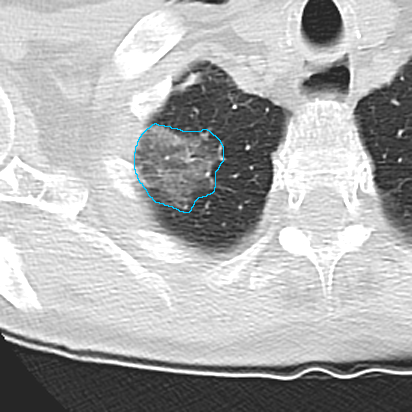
Thoracic CT, axial slice, magnified, lung window settings.
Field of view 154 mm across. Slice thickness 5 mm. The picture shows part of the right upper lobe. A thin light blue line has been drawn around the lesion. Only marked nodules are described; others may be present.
- Findings: A mass is seen in the right upper lobe; it measures about 34 by 33 mm on this slice.